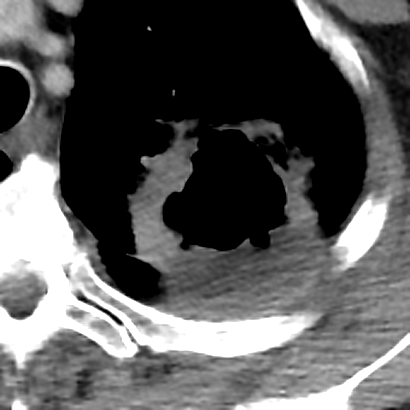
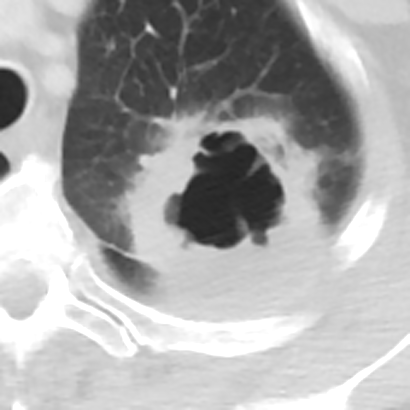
CT of the chest, magnified axial slice, mediastinal window, then lung window.
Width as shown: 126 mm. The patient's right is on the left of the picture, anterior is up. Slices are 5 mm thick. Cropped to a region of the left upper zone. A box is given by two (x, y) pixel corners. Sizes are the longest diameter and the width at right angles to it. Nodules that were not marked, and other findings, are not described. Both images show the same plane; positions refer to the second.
Findings: This slice shows a rounded cavitating lung mass of about 73 x 70 mm in the left upper lung. There is cavitation within it. Position: (116, 99)-(334, 317).
Summary: Cavitating lung mass in the upper zone of the left lung, 73 mm.